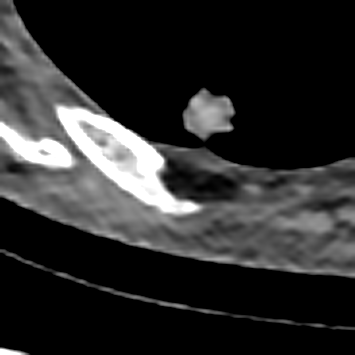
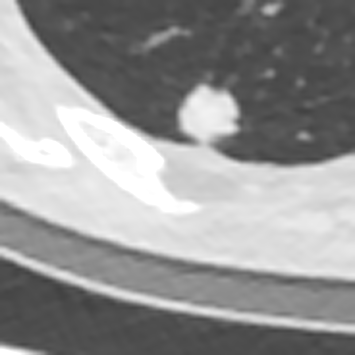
CT of the chest, multiplanar views of a pulmonary nodule.
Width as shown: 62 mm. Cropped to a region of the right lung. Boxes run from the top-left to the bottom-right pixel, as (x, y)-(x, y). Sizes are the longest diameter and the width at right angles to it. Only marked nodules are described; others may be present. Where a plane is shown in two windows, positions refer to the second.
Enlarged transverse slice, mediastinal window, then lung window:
Solid pulmonary nodule in the right lung, in contact with the chest wall pleura, about 1.1 x 1.0 cm. It is dense throughout, with no ground-glass part. It lies within (181, 89)-(238, 142).
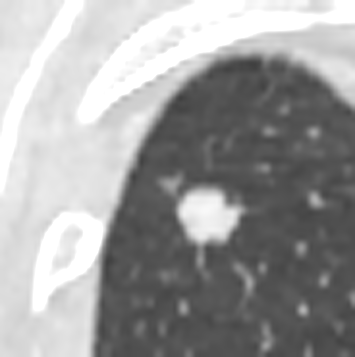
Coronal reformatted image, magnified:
There is a solid pulmonary nodule in the right lung, measuring about 1.1 x 1.0 cm. Its bounding box is (182, 186)-(239, 242).
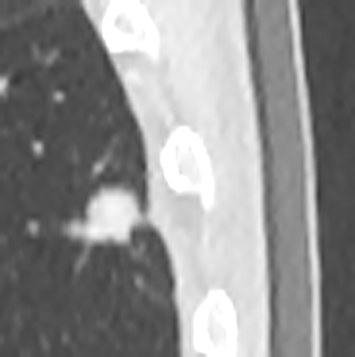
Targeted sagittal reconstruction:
This plane shows a solid pulmonary nodule of about 1.2 x 1.0 cm in the right lung. Location on the image: (88, 186)-(139, 242).
Impression: Solid pulmonary nodule in the right lung. It is 1.1 x 1.0 cm at its widest and spans 10 mm craniocaudally.